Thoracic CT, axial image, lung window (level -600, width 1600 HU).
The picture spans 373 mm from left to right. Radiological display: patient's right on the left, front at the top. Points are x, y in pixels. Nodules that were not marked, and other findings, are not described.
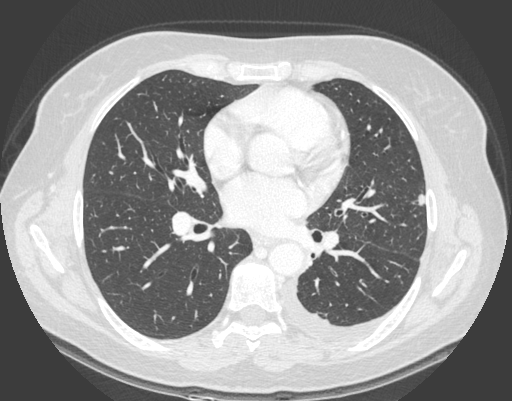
Description: This slice shows a solid lung nodule of about 0.9 x 0.6 cm in the left lung, against the costal pleura. It is of uniform soft-tissue density and hides the vessels within it. It lies at (422, 198).
Conclusion: 0.9 cm solid lung nodule in the left lung.